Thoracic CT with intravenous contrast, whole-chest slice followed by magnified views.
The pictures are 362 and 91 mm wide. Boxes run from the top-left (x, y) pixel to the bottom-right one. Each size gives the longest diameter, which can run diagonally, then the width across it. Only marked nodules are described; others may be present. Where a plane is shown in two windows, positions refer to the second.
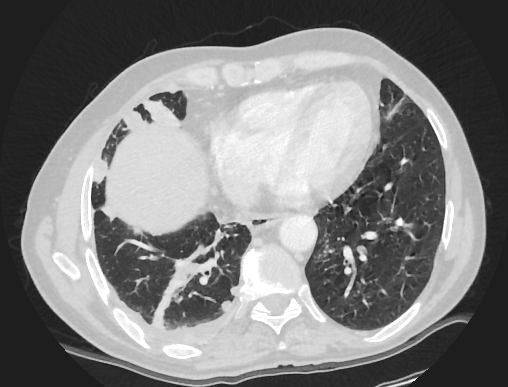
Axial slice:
Five lesions are seen on this slice. (1) Solid lesion, 18 by 11 mm, in the right basal zone, within (93, 159) to (109, 183). (2) 18 by 15 mm lesion in the right basal zone, within (124, 110) to (148, 131). (3) Lesion, 32 by 16 mm, in the basal zone of the right lung, within (143, 100) to (181, 127). (4) Lung nodule, 8 mm, in the basal zone of the right lung, posterior, within (222, 301) to (231, 311). (5) Lung nodule, 7 by 5 mm, in the basal zone of the right lung, posterior, within (231, 287) to (238, 296).
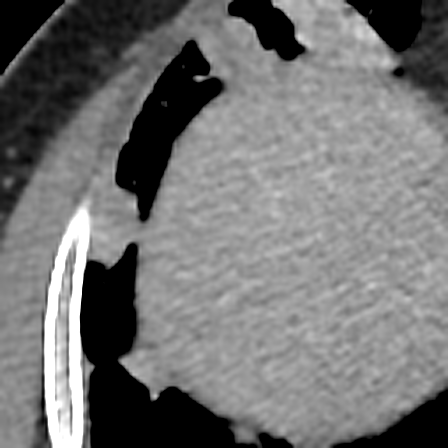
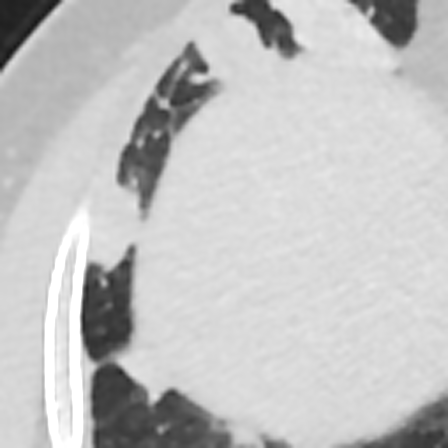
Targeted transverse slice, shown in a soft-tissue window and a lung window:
This slice shows two pulmonary nodules. (1) 18 by 11 mm solid lesion in the right basal lung, within (88, 183) to (147, 271). (2) Lesion, 18 by 15 mm, in the right lung, within (198, 11) to (283, 87).
Summary: These slices show multiple lesions in the right lung.